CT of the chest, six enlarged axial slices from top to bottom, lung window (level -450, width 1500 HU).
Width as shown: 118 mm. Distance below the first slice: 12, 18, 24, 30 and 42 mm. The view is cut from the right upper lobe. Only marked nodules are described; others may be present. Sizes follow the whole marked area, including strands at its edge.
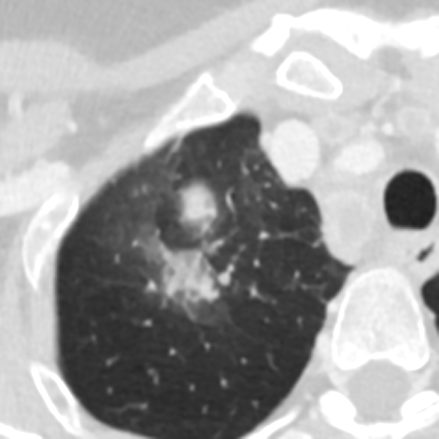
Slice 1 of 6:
A solid mass is seen in the right upper lobe; it measures about 33 x 25 mm on this slice. It is larger on the slices below.
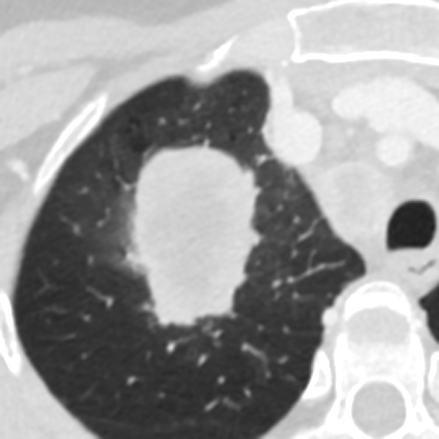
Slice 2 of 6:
About 51 x 37 mm here. It is of uniform soft-tissue density and hides the vessels within it.
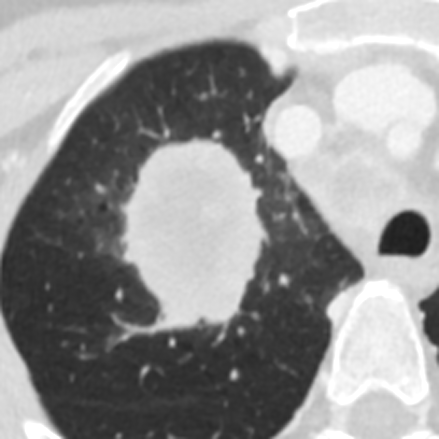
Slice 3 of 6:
About 53 x 40 mm here.
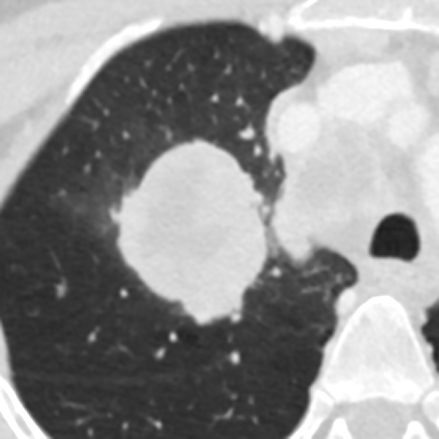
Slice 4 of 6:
About 51 x 42 mm here.
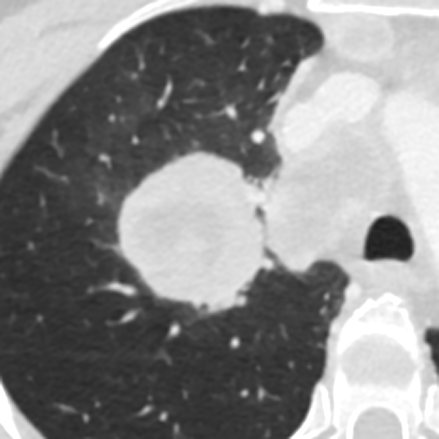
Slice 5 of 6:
The mass measures about 44 x 41 mm here.
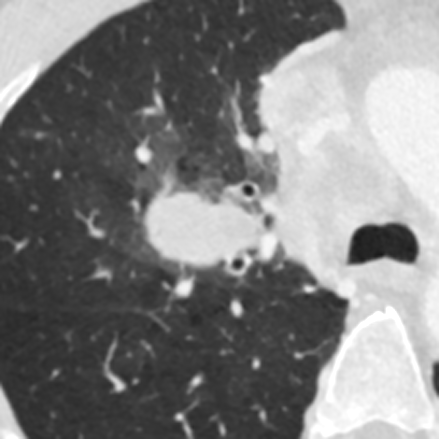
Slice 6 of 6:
The mass measures about 33 x 24 mm here. It is larger on the slices above.
Conclusion: Solid mass in the right upper lobe, up to 53 mm on these images.